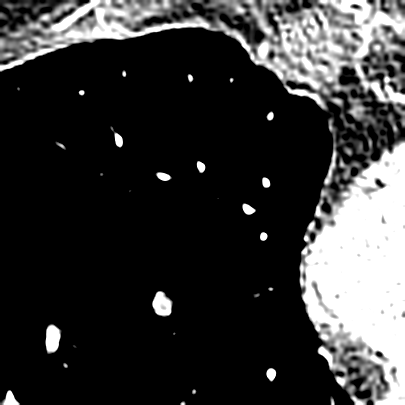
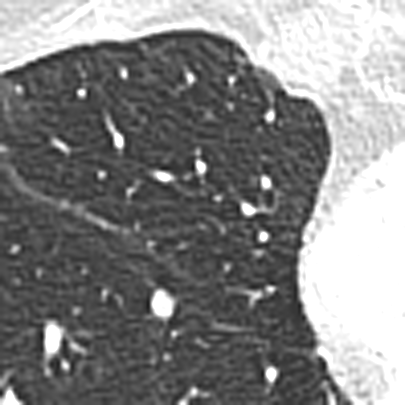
Chest CT, magnified transverse slice, mediastinal window, then lung window.
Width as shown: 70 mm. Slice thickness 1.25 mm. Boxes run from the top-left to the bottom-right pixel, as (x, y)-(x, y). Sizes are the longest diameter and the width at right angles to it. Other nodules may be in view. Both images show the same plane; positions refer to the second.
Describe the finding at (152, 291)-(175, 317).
Nodule in the lung, away from the chest wall, about 4 mm.